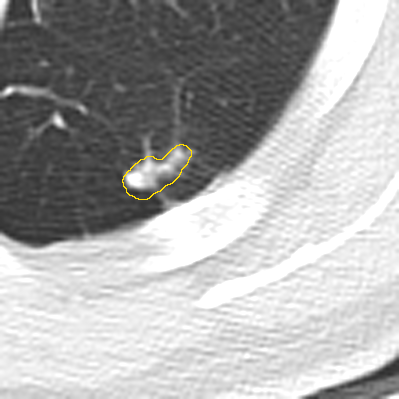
CT of the chest, enlarged axial slice, lung window.
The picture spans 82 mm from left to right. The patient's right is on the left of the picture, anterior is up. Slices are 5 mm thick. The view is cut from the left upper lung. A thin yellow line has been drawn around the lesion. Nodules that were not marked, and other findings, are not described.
Solid nodule in the left upper lung, about 15 by 7 mm.